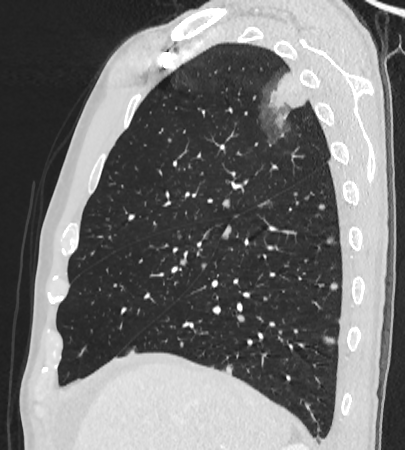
CT of the lungs with intravenous contrast, sagittal reconstruction, lung window.
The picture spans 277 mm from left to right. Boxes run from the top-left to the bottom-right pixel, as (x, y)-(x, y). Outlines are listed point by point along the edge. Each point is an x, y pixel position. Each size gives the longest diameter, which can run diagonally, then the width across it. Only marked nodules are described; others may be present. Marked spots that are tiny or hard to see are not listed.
FINDINGS: At least eight lesions are seen on this plane. (1) Nodule, 5 mm, in the lower lung, anteriorly, within (128, 349)-(135, 354). (2) Nodule, 3 mm, in the mid lung, at (179, 236). (3) 4 mm nodule in the basal zone, at (229, 368). (4) 42 by 30 mm part-solid mass in the upper lung, posteriorly, outline (294, 75) (284, 73) (278, 79) (276, 88) (267, 95) (260, 95) (259, 120) (262, 121) (262, 127) (290, 127) (290, 123) (285, 121) (288, 114) (295, 107) (305, 105) (308, 92). (5) Nodule, 4 mm, in the mid lung, posterior, at (307, 198). (6) 5 mm nodule in the mid zone, posterior, within (318, 205)-(325, 209). (7) 7 by 4 mm nodule in the lower lung, posteriorly, within (325, 338)-(334, 343). (8) Nodule, 7 by 5 mm, in the lower lung, posterior, within (330, 282)-(337, 290).
Summary: Multiple pulmonary lesions, up to 42 mm here.